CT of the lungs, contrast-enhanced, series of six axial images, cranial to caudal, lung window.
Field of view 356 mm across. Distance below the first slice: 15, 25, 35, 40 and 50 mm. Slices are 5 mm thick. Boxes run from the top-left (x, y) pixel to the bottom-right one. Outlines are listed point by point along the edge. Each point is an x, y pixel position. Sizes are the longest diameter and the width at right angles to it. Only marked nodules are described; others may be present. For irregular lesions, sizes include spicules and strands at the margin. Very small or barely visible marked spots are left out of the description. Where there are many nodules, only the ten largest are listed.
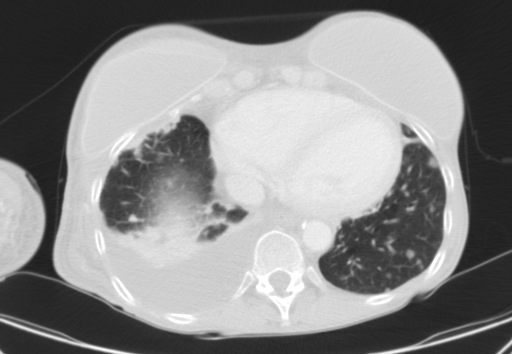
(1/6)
This slice shows at least ten nodules. (1) 9 x 7 mm nodule in the right lower zone, posterior, within (129, 214) to (141, 223). (2) 11 x 6 mm solid lesion in the right lower zone, anteriorly, within (134, 144) to (142, 159). (3) Irregular nodule or cluster of touching nodules, 21 x 8 mm, in the lower zone of the right lung, anteriorly, outline 179,115 161,129 155,132 158,133 162,128 164,129 165,133 168,133 171,130 176,129 177,124 181,120. (4) 27 x 20 mm irregular nodule or cluster of touching nodules in the lower zone of the right lung, outline 216,177 212,186 212,202 204,211 205,214 213,214 213,204 218,204 226,211 231,211 235,208 232,201 227,196. (5) 4 mm nodule in the lower zone of the left lung, posterior, at (387, 289). (6) Nodule, 4 mm, in the lower zone of the left lung, posteriorly, at (388, 274). (7) 7 mm nodule in the lower zone of the left lung, posterior, abutting the pleura, within (406, 250) to (415, 259). (8) Cluster of touching nodules or irregular nodule, 9 x 5 mm, in the left lower zone, posterior, against the costal pleura, within (416, 259) to (423, 271). (9) Nodule, 8 mm, in the left lower zone, abutting the pleura, within (428, 158) to (437, 169). (10) 5 mm irregular nodule or cluster of touching nodules in the lower zone of the left lung, peripheral, within (430, 206) to (439, 216).
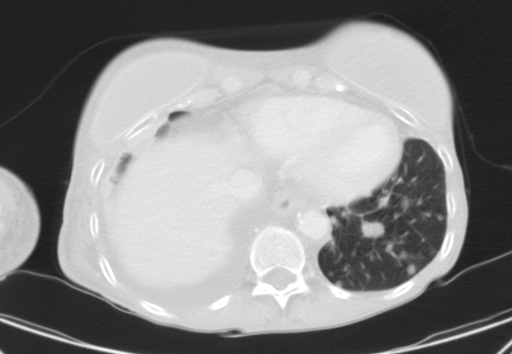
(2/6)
This slice shows many lesions. (1) Band-like opacity, 72 x 14 mm, in the right lower lung, anteriorly, outline 167,116 138,135 123,150 106,182 104,198 108,196 116,182 119,157 123,153 129,153 134,155 151,144 154,141 155,133 160,126 166,121. (2) 8 x 5 mm nodule in the left lower zone, within (330, 216) to (339, 227). (3) Nodule, 6 mm, in the left lower zone, within (341, 210) to (348, 218). (4) 18 x 12 mm solid nodule in the left lower lobe, surrounded by aerated lung, within (361, 222) to (385, 236). (5) Nodule, 14 x 6 mm, in the lower zone of the left lung, outline 390,194 379,200 377,209 383,207 386,204. (6) Nodule, 7 mm, in the left lower lobe, posteriorly, within (385, 244) to (393, 252). (7) 8 x 6 mm nodule in the left lower zone, within (400, 197) to (409, 208). (8) 8 mm nodule in the left lower lobe, posterior, within (406, 265) to (415, 275). (9) Nodule, 5 mm, in the left lower zone, surrounded by aerated lung, within (416, 200) to (423, 205). (10) 5 mm nodule in the left lower zone, close to the pleura, within (437, 215) to (443, 220).
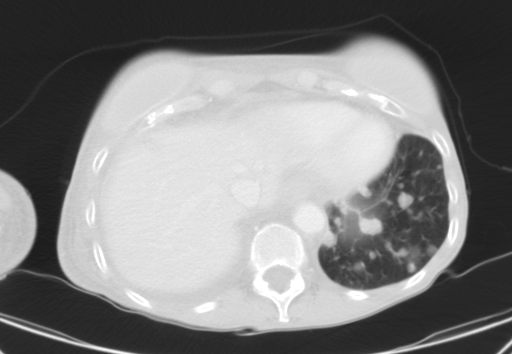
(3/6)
This slice shows many nodules. (1) Nodule, 11 x 9 mm, in the left lower zone, abutting the pleura, within (323, 232) to (336, 246). (2) 10 x 8 mm nodule in the left lower zone, posteriorly, within (353, 263) to (365, 273). (3) Cluster of touching nodules or irregular nodule, 10 x 10 mm, in the left lower lung, within (361, 186) to (381, 199). (4) 19 x 14 mm solid nodule in the left lower lobe, surrounded by aerated lung, within (359, 218) to (381, 236). (5) Nodule, 6 mm, in the lower zone of the left lung, posterior, within (369, 251) to (375, 260). (6) Irregular nodule or cluster of touching nodules, 19 x 9 mm, in the left lower lobe, posterior, outline 385,243 385,247 395,256 405,257 407,259 408,252 406,249 400,248 395,251 391,248 390,242. (7) Cluster of touching nodules or irregular nodule, 16 x 12 mm, in the left lower lung, away from the chest wall, within (397, 193) to (413, 213). (8) Nodule, 8 mm, in the left lower lobe, posterior, within (407, 263) to (416, 273). (9) Nodule, 10 x 9 mm, in the left lower lobe, posterior, within (411, 248) to (424, 261). (10) Nodule, 8 mm, in the left lower lobe, posterior, within (429, 245) to (438, 255).
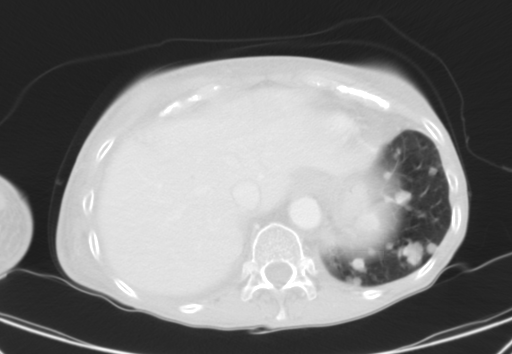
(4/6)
There are nine pulmonary nodules on this slice. (1) Nodule, 12 x 7 mm, in the lower zone of the left lung, posterior, abutting the pleura, within (345, 276) to (361, 285). (2) 14 x 11 mm nodule in the lower zone of the left lung, posteriorly, within (349, 258) to (366, 274). (3) 6 mm nodule in the left lower zone, posteriorly, within (368, 249) to (375, 256). (4) Nodule, 6 mm, in the left lower lung, within (385, 173) to (392, 180). (5) Nodule, 10 x 5 mm, in the left lower lung, anteriorly, peripheral, within (393, 148) to (401, 161). (6) 16 x 12 mm nodule in the lower zone of the left lung, away from the chest wall, within (395, 191) to (411, 211). (7) 21 x 19 mm nodule in the left lower lobe, posterior, within (394, 239) to (423, 266). (8) Nodule, 8 mm, in the left lower lobe, posteriorly, within (427, 243) to (437, 254). (9) Nodule, 8 x 6 mm, in the left lower lung, within (427, 168) to (437, 175).
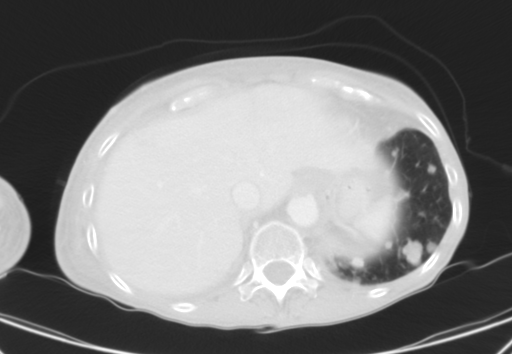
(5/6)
Five nodules are seen on this slice. (1) Nodule, 10 x 8 mm, in the lower zone of the left lung, posterior, within (351, 258) to (364, 269). (2) Nodule, 6 x 4 mm, in the left lower lung, anteriorly, within (392, 149) to (398, 156). (3) 20 x 15 mm nodule in the left lower lobe, posteriorly, within (400, 239) to (423, 266). (4) Nodule, 9 x 7 mm, in the left lower lobe, posteriorly, within (427, 242) to (437, 254). (5) 7 mm nodule in the lower zone of the left lung, within (428, 164) to (435, 173).
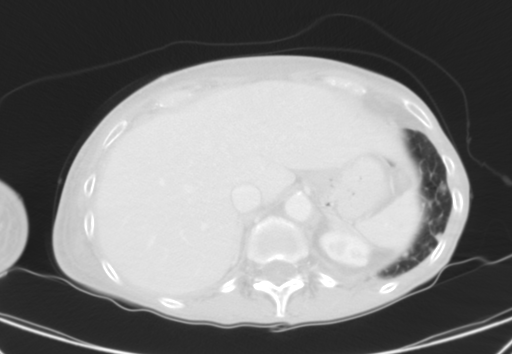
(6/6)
At least two nodules are seen on this slice. (1) 8 x 4 mm nodule in the lower zone of the left lung, posteriorly, abutting the pleura, within (431, 233) to (441, 240). (2) Nodule, 10 x 6 mm, in the left lower zone, within (438, 181) to (446, 194).
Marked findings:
These slices show multiple lesions in both lungs.